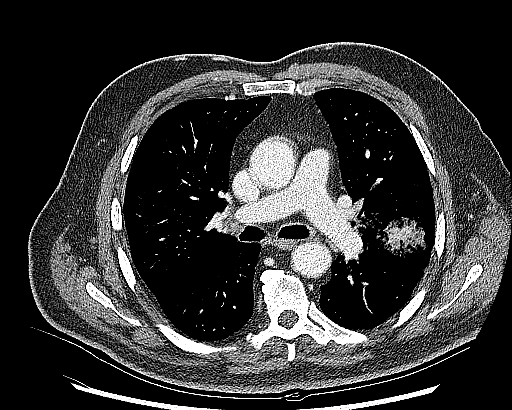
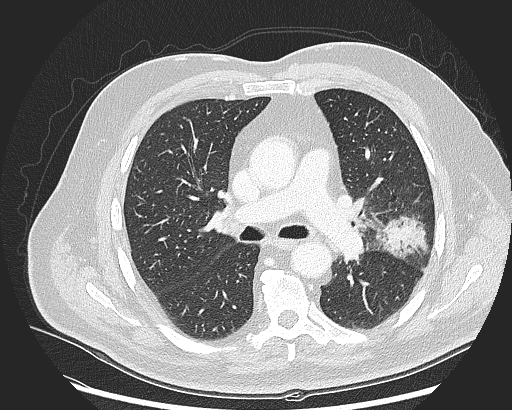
CT of the chest with intravenous contrast, axial slice, shown in a soft-tissue window and a lung window.
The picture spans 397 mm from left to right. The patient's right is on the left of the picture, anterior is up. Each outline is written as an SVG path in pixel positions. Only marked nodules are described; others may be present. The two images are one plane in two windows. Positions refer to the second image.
- Findings: This slice shows a solid mass of about 44 by 36 mm in the left mid lung, subpleural.
- Position: M373 244L375 248L381 249L402 260L411 254H425L427 252V246L425 243V223L415 215H400L378 230Z.
- Impression: 44 mm solid mass in the left mid zone.